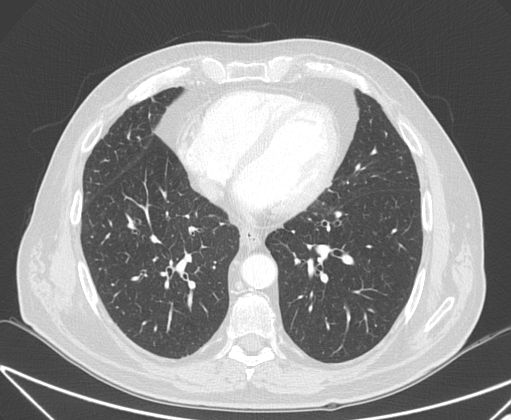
CT of the lungs, contrast-enhanced, four axial slices from top to bottom, lung window.
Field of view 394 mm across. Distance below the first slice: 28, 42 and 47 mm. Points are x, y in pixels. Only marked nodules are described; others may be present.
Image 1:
No nodule is marked on this slice.
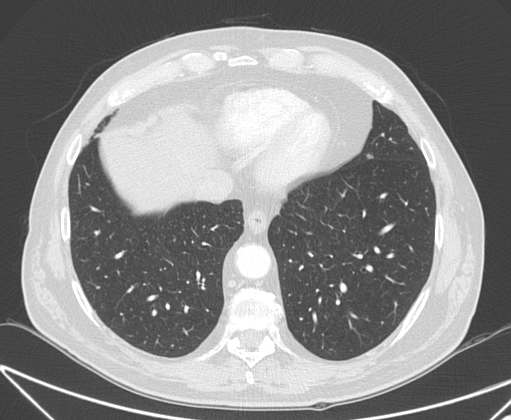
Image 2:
There is a subsolid lung nodule in the left lower zone, anterior, measuring about 6 mm. It is mainly of ground-glass density. Location on the image: (369, 156).
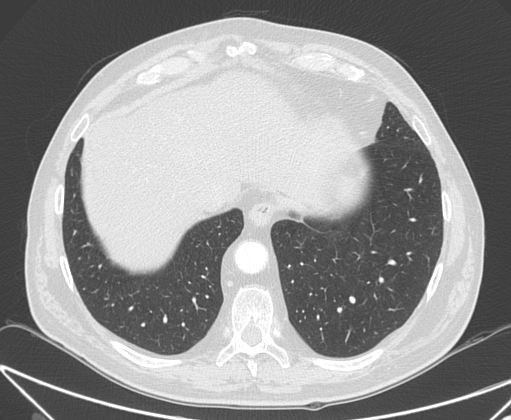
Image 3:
No nodule is recorded at this level.
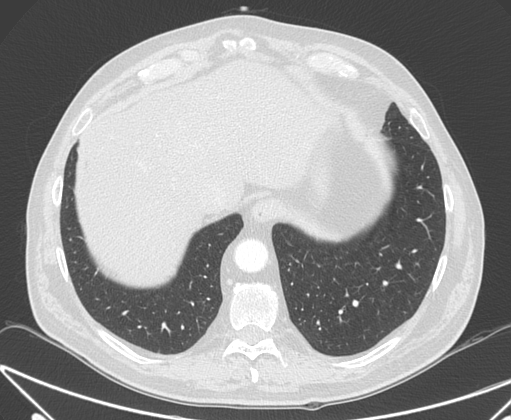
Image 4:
No nodule is marked on this slice.
Summary: Subsolid lung nodule in the left lower zone, up to 6 mm on these images.